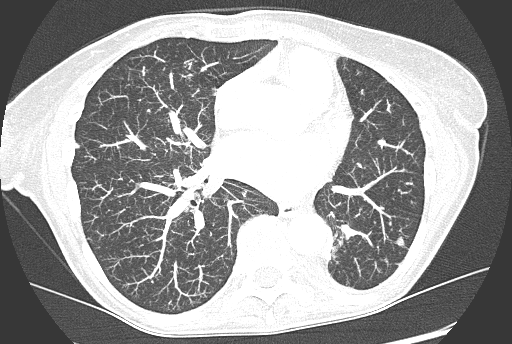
CT of the chest with intravenous contrast, axial maximum intensity projection, 9 mm slab, lung window.
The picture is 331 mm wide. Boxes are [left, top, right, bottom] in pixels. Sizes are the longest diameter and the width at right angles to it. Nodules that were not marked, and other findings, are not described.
Findings: There are two pulmonary nodules on this projection. (1) Lung nodule, 6 x 4 mm, in the right lung, within [74, 140, 80, 149]. (2) Lung nodule, 6 mm, in the left lung, posterior, within [396, 236, 405, 245].
Summary: Multiple pulmonary nodules in both lungs, up to 6 mm here.